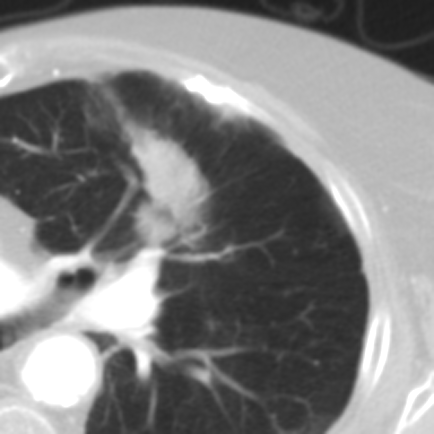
CT of the chest, targeted axial image, lung window settings.
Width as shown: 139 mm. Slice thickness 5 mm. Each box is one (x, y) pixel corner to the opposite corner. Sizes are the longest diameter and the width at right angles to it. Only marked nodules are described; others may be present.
On this image: There is a solid mass in the lung, measuring about 4.1 x 2.9 cm. It lies within (125, 124) to (209, 245).